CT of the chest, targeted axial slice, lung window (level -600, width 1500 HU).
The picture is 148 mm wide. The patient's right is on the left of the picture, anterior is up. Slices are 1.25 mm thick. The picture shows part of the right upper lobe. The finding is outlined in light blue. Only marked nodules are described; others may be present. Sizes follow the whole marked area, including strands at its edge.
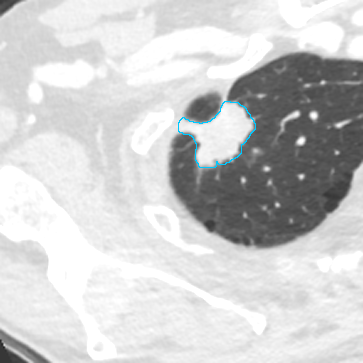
There is an irregularly shaped solid lung mass in the right upper lobe, against the costal pleura, measuring about 30 by 25 mm.